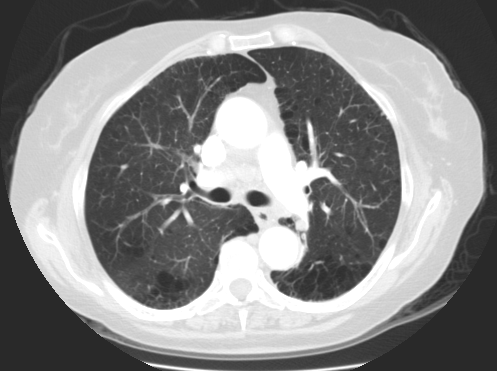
Chest CT, four axial slices from top to bottom, lung window.
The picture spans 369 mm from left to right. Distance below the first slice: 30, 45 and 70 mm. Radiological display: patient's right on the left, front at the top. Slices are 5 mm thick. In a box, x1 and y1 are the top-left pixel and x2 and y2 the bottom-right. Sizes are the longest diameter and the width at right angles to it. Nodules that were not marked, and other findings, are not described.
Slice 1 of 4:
No marked nodule on this slice.
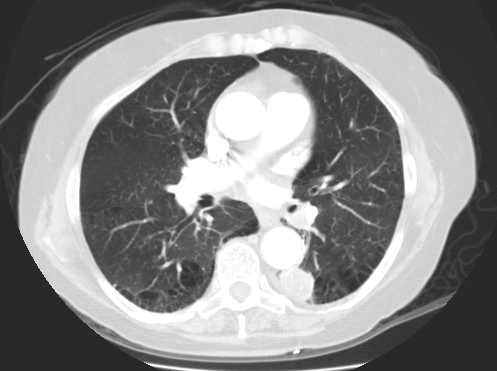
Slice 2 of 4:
This slice shows an oval solid nodule of about 28 by 18 mm in the left mid lung, posterior. It is of uniform soft-tissue density and hides the vessels within it. Position: x1=281 y1=267 x2=313 y2=301.
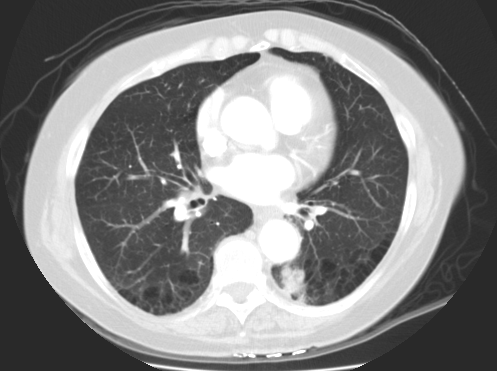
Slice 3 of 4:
At this level it is about 22 by 18 mm. Location on the image: x1=282 y1=267 x2=304 y2=294.
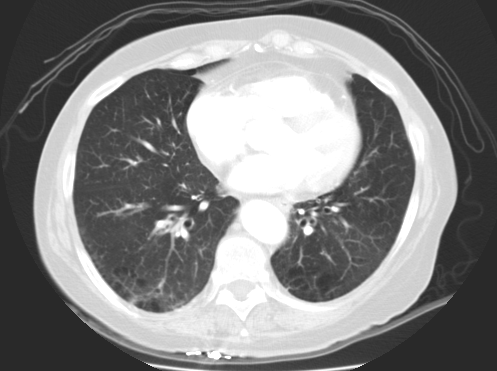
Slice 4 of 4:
No nodule is marked on this slice.
Summary: Solid nodule in the left mid zone, up to 28 mm on these images.